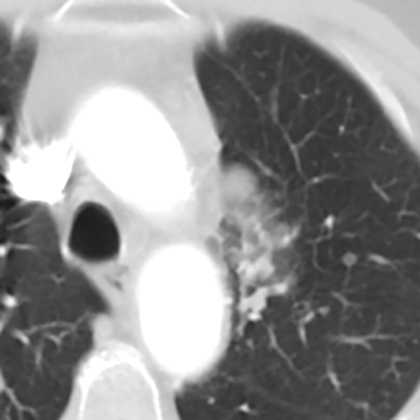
CT of the lungs, magnified axial image, lung window (level -450, width 1500 HU).
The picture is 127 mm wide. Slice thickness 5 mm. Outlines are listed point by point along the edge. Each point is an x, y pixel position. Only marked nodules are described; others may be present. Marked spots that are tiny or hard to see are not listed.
Findings: At least two lesions are seen on this slice. (1) Solid mass, 47 by 25 mm, outline 234,166 222,181 216,227 239,312 244,319 256,321 272,297 290,285 282,271 282,258 300,234 300,223 284,215 253,173. (2) 4 mm nodule, surrounded by aerated lung, outline 345,252 341,260 351,264 355,256 352,252.
Summary: Multiple pulmonary lesions, up to 47 mm here.